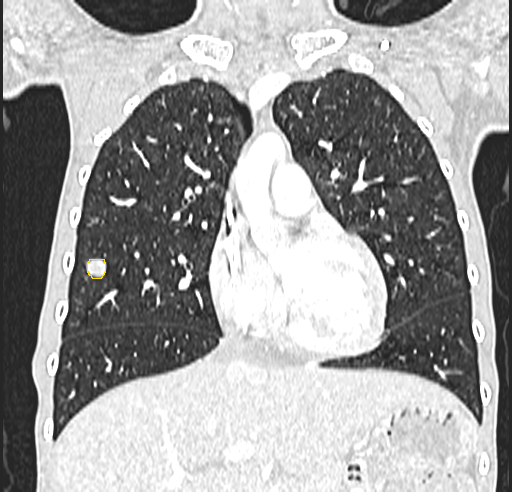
CT of the chest with intravenous contrast, coronal reconstruction, lung window settings.
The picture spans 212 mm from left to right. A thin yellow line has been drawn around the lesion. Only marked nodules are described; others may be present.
FINDINGS: There is a rounded solid pulmonary nodule in the right lung, measuring about 0.8 x 0.8 cm. It is dense throughout, with no ground-glass part.